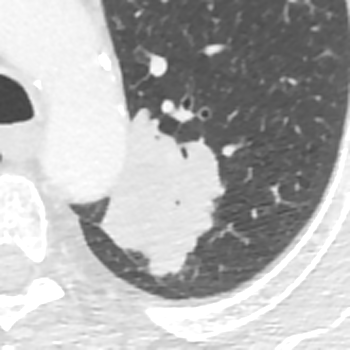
CT of the lungs, enlarged transverse slice, lung window settings.
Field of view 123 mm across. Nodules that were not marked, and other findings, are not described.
{"findings": "A solid mass is seen in the lung, against the mediastinum or hilum; it measures about 58 by 42 mm on this slice.", "appearance": "It is of uniform soft-tissue density and hides the vessels within it."}